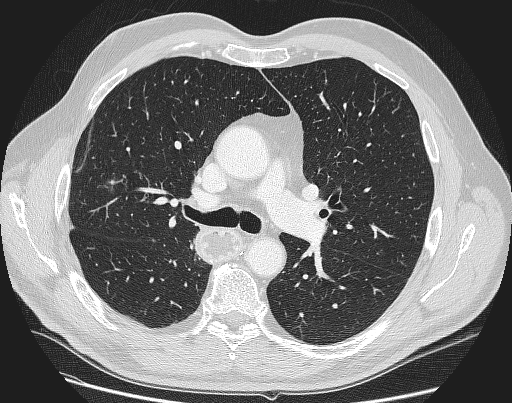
Thoracic CT with intravenous contrast, axial slice, lung window settings.
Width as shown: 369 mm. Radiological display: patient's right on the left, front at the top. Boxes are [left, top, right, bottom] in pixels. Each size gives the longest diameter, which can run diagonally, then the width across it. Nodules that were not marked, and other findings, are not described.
Description: There is a pulmonary nodule in the right lung, measuring about 6 x 4 mm. It is larger on the slices below. Position: [109, 180, 118, 185].